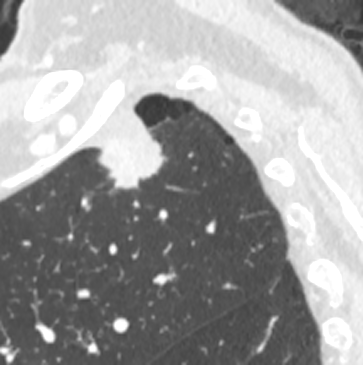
CT of the lungs, sagittal reformat, magnified, lung window (level -600, width 1500 HU).
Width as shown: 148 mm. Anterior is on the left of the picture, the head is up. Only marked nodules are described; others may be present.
Description: There is a solid mass in the lung, measuring about 3.1 x 2.5 cm. It is of uniform soft-tissue density and hides the vessels within it.
Conclusion: 3.1 cm solid mass in the lung.